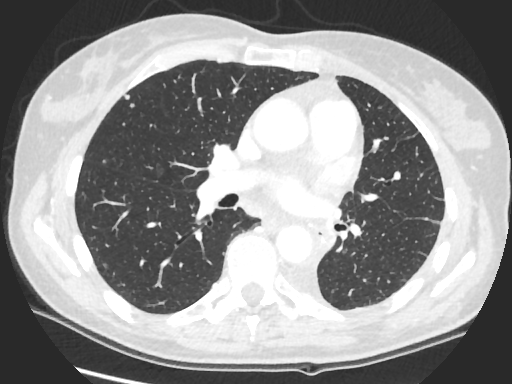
CT of the chest, contrast-enhanced, axial image, lung window.
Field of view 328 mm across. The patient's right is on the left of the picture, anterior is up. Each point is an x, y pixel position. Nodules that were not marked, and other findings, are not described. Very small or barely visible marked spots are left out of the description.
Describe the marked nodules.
At least three nodules are seen on this slice. (1) Pulmonary nodule, 3 mm, in the right mid zone, at (104, 161). (2) 4 mm pulmonary nodule in the right mid lung, anterior, in contact with the chest wall pleura, at (127, 97). (3) 3 mm pulmonary nodule in the mid zone of the right lung, anterior, subpleural, at (132, 105).